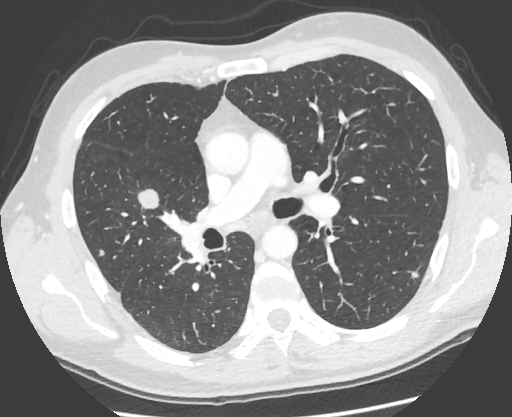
CT of the chest, series of six axial images, cranial to caudal, lung window settings.
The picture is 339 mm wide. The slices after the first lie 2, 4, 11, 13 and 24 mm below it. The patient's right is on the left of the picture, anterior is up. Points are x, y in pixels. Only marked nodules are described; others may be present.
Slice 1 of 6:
There are three pulmonary nodules on this slice. (1) Nodule, 5 mm, in the right mid zone, subpleural, at (102, 252). (2) Solid nodule, 15 by 14 mm, in the right mid lung, away from the chest wall, at (149, 200). (3) 6 by 4 mm nodule in the left mid lung, posteriorly, close to the pleura, at (413, 275).
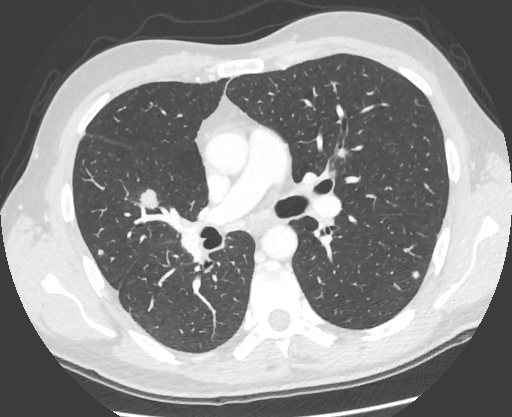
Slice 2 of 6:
There are three pulmonary nodules on this slice. (1) Nodule, 4 mm, in the right mid lung, at (98, 251). (2) 14 by 12 mm solid nodule in the right mid lung, at (149, 199). (3) Nodule, 6 mm, in the mid zone of the left lung, posterior, close to the pleura, at (414, 275).
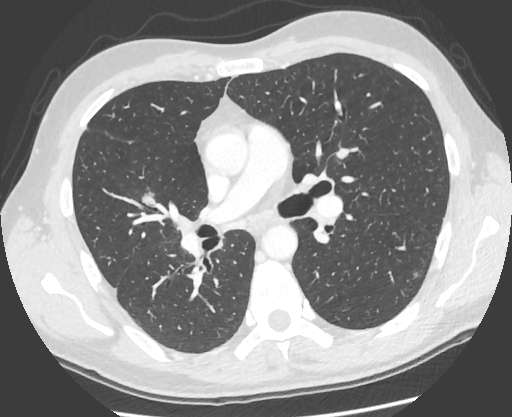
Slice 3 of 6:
Solid nodule in the right mid lung, about 9 by 7 mm. It lies at (148, 200).
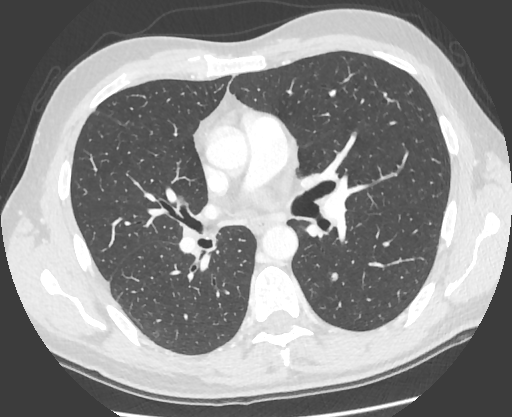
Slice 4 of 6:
This slice shows a nodule of about 6 mm in the left mid zone, posterior, surrounded by aerated lung. Location on the image: (334, 277).
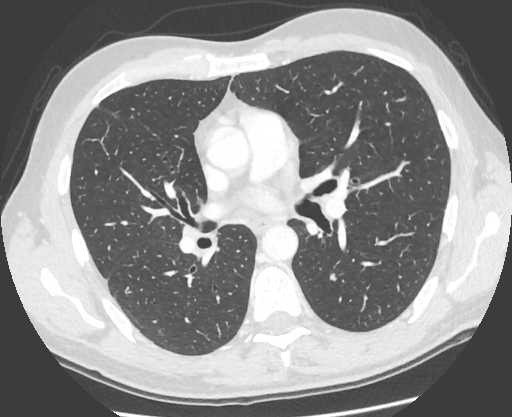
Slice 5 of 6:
There is a nodule in the mid zone of the left lung, posteriorly, measuring about 5 mm. It lies at (333, 276).
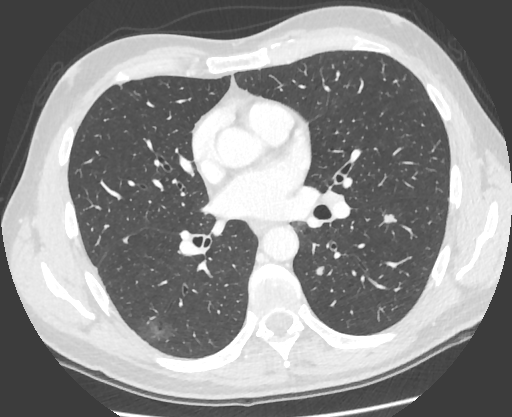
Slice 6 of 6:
This slice shows two pulmonary nodules. (1) 6 mm nodule in the left mid lung, posterior, away from the chest wall, at (320, 270). (2) Nodule, 6 mm, in the mid zone of the left lung, surrounded by aerated lung, at (390, 219).
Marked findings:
Multiple pulmonary nodules in both lungs.